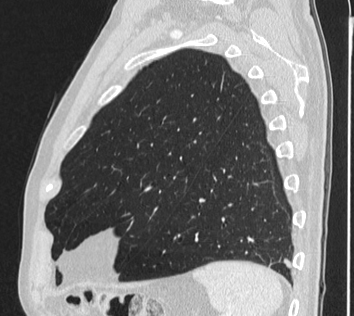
CT of the lungs, sagittal reformatted image, lung window (level -450, width 1500 HU).
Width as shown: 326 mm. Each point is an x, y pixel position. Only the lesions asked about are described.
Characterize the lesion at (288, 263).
Oval solid nodule in the lower lobe, posterior, about 9 by 6 mm. It is of uniform soft-tissue density and hides the vessels within it.